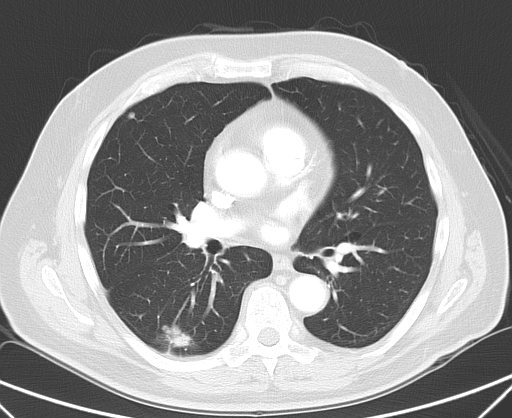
CT of the lungs, an overview slice, then enlarged views.
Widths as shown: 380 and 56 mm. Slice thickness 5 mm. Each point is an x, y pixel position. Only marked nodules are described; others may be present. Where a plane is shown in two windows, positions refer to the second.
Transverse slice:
There are two pulmonary nodules on this slice. (1) 6 mm nodule in the right mid lung, anteriorly, close to the pleura, at (132, 115). (2) Nodule, 25 x 15 mm, in the right mid zone, posterior, at (177, 338).
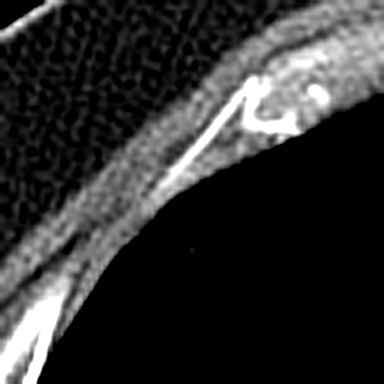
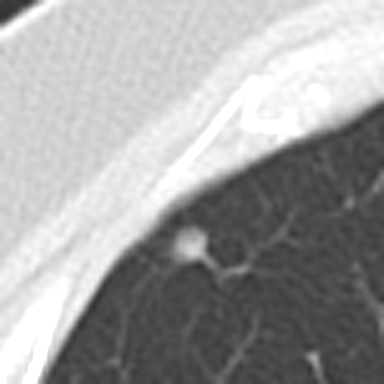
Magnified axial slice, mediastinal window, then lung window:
Nodule in the lung, subpleural, about 6 mm. Position: (194, 246).
Conclusion: These slices show two nodules in the right lung.